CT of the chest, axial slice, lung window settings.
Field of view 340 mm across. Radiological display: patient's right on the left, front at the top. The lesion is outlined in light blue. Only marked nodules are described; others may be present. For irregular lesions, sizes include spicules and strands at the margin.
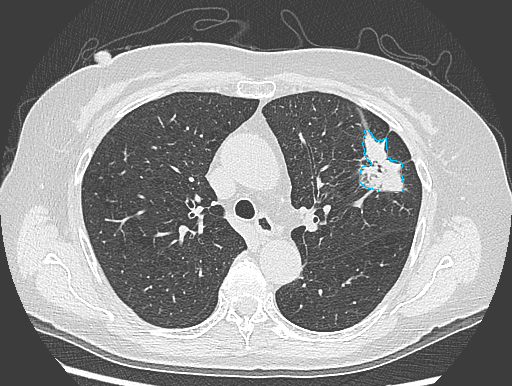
- Findings: This slice shows a solid mass of about 46 x 30 mm in the left upper lobe.
- Impression: Solid mass in the left upper lobe, 46 mm.